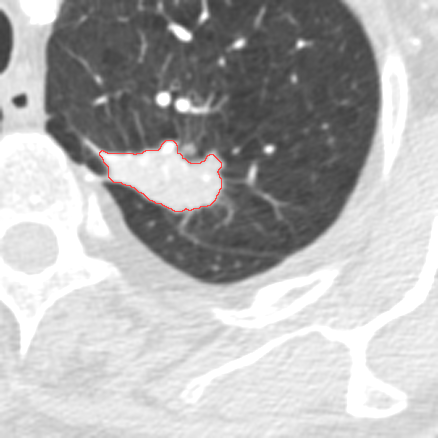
CT of the lungs, axial image, magnified, lung window (level -600, width 1600 HU).
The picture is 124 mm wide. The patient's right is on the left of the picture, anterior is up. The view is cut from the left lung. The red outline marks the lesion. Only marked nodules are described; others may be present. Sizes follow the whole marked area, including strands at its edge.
- Findings: There is a lobulated or irregular solid mass in the left lung, measuring about 35 x 18 mm.